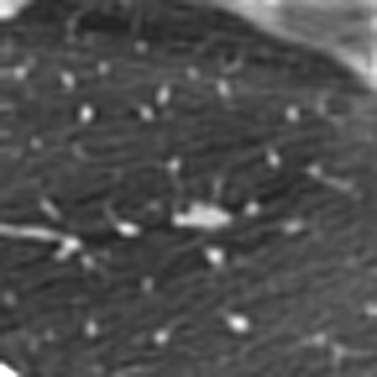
CT of the chest, axial image, magnified, lung window settings.
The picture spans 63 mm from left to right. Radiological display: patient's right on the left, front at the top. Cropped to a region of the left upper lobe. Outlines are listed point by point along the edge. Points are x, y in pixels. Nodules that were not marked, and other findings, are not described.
This slice shows a solid lung nodule of about 8 x 5 mm in the left upper lobe. This slice passes near its lower edge. Outline: 189,212 191,229 227,229 233,223 209,204 195,205.